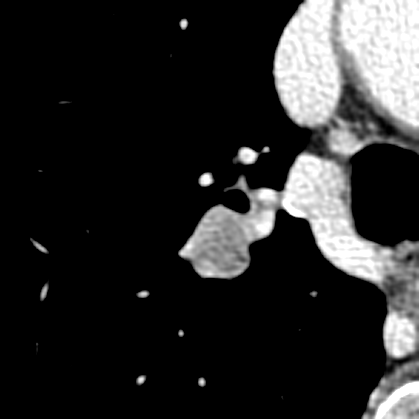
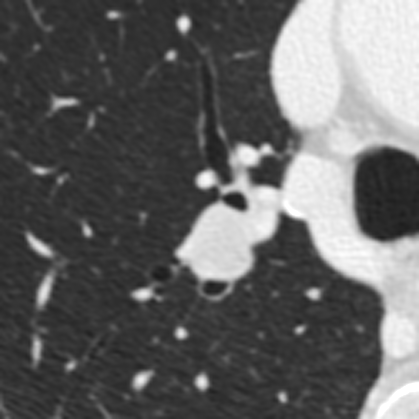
Thoracic CT, targeted transverse slice, mediastinal window, then lung window.
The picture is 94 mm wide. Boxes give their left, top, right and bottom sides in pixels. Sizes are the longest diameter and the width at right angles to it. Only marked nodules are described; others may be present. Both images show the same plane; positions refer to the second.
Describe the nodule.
Solid nodule in the lung, about 17 x 13 mm.
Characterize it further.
On the soft-tissue window it remains visible, about 70 HU.
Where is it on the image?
It lies within left=194, top=205, right=250, bottom=281.